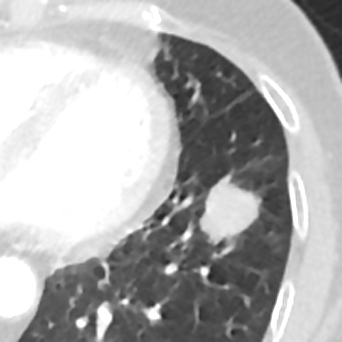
Chest CT, axial slice, magnified, lung window settings.
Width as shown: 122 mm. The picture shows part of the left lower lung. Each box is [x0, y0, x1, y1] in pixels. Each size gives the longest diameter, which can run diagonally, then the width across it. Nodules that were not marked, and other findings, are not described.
- Findings: A solid nodule is seen in the lower zone of the left lung; it measures about 23 by 19 mm on this slice.
- Position: [201, 177, 256, 240].